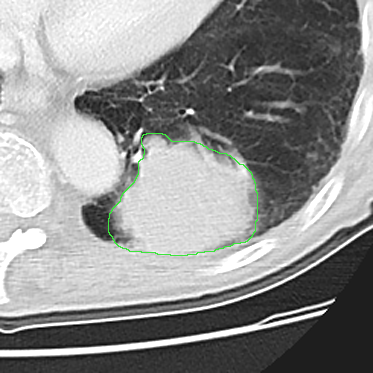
Chest CT, magnified axial slice, lung window (level -450, width 1500 HU).
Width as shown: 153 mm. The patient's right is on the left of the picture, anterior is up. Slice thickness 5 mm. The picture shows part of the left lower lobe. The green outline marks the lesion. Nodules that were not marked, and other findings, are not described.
- Findings: A solid mass is seen in the left lower lobe; it measures about 6.2 x 5.4 cm on this slice.